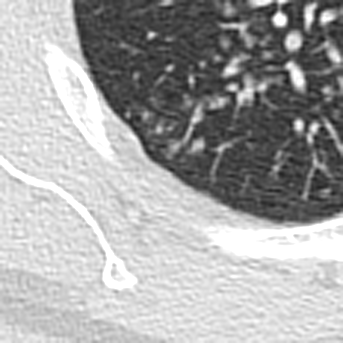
Chest CT, axial slice, magnified, lung window settings.
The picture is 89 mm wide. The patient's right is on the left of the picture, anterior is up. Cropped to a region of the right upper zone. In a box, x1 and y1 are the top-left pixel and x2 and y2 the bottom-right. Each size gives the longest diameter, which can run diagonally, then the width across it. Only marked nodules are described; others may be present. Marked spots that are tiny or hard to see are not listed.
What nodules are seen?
At least four nodules are seen on this slice. (1) 5 by 3 mm pulmonary nodule in the right upper lung, close to the pleura, within x1=169 y1=139 x2=184 y2=153. (2) Cluster of touching nodules or irregular nodule, 9 by 5 mm, in the right upper lung, close to the pleura, within x1=184 y1=95 x2=206 y2=126. (3) Pulmonary nodule, 5 mm, in the upper zone of the right lung, peripheral, within x1=190 y1=139 x2=206 y2=156. (4) 6 mm pulmonary nodule in the upper zone of the right lung, close to the pleura, within x1=207 y1=93 x2=230 y2=111.